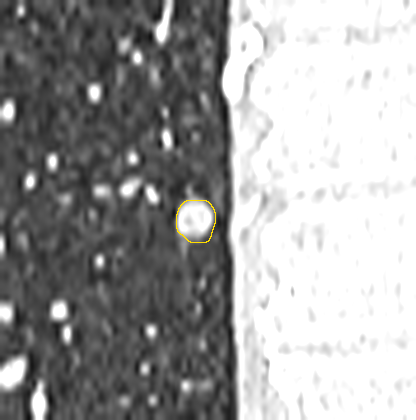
CT of the lungs, magnified coronal reformatted image, lung window settings.
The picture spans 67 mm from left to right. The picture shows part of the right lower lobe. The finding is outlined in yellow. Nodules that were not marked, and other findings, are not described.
- Findings: There is a solid lung nodule in the right lower lobe, measuring about 7 mm.